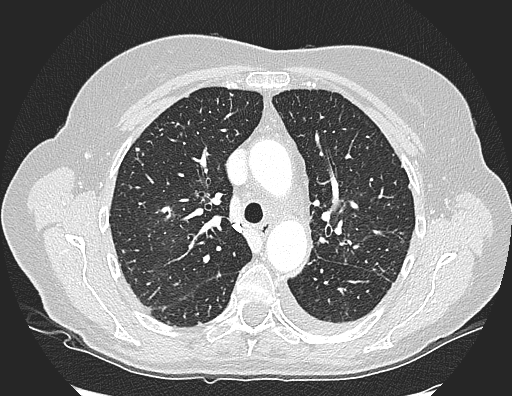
Thoracic CT with intravenous contrast, five axial slices from top to bottom, lung window (level -500, width 1500 HU).
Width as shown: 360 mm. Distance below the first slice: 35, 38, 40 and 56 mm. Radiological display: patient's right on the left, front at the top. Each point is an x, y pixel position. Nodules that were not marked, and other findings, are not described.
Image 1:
Nodule in the right upper lobe, anterior, peripheral, about 4 mm. It lies about 3 mm from the chest wall pleura. Position: (137, 149).
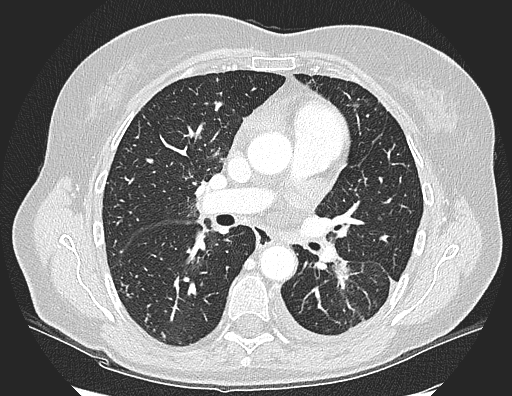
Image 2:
Nodule in the mid zone of the left lung, posterior, about 16 x 10 mm. Position: (342, 271).
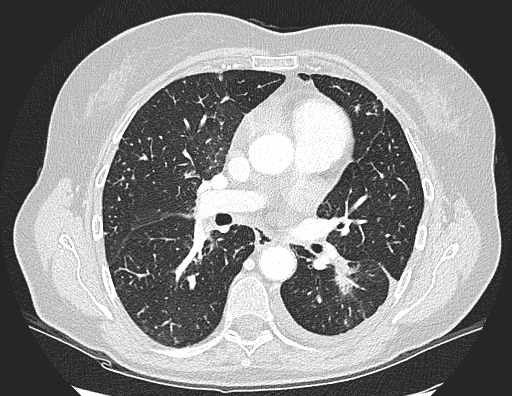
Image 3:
There is a nodule in the mid zone of the left lung, posterior, measuring about 24 x 11 mm. It lies at (342, 281).
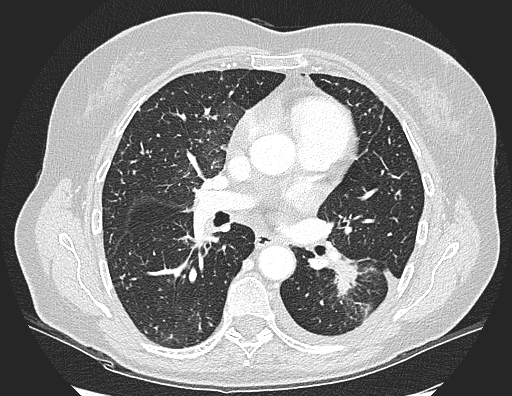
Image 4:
Nodule in the mid zone of the left lung, posterior, about 29 x 18 mm. Position: (346, 275).
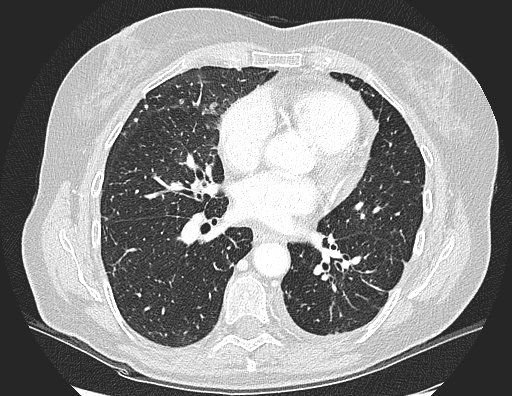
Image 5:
A nodule is seen in the right mid lung, anterior, subpleural; it measures about 3 mm on this slice. Distance to the pleura is about 4 mm. Position: (136, 120).
IMPRESSION: Multiple pulmonary nodules in both lungs.